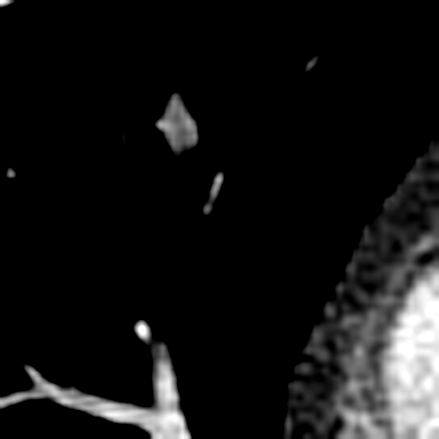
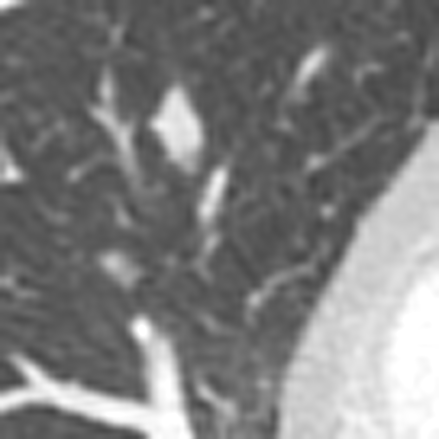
CT of the chest, several views of one nodule.
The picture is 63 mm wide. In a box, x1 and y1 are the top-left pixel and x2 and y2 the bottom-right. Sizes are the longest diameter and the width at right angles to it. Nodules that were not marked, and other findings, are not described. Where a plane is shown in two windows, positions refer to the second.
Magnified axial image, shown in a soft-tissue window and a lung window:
This slice shows a solid nodule of about 1.3 x 0.7 cm in the lung, surrounded by aerated lung. It is dense throughout, with no ground-glass part. Location on the image: x1=155 y1=84 x2=206 y2=171.
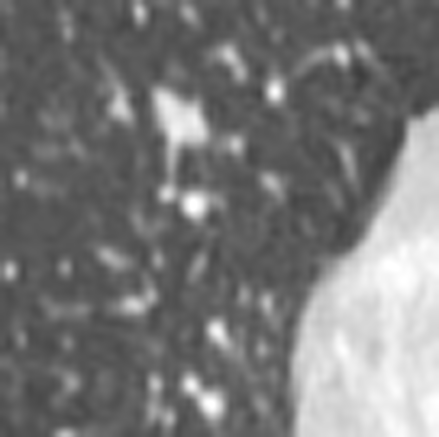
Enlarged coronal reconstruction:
A solid nodule is seen in the lung; it measures about 1.0 x 0.6 cm on this plane. Its bounding box is x1=154 y1=90 x2=212 y2=138.
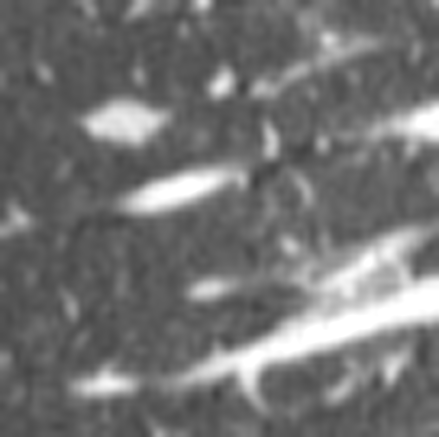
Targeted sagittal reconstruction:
There is an oval solid nodule in the lung, measuring about 1.1 x 0.6 cm. Position: x1=86 y1=97 x2=165 y2=138.
Impression: Solid nodule in the lung. It has a volume of about 310 mm³ and a craniocaudal extent of 7 mm.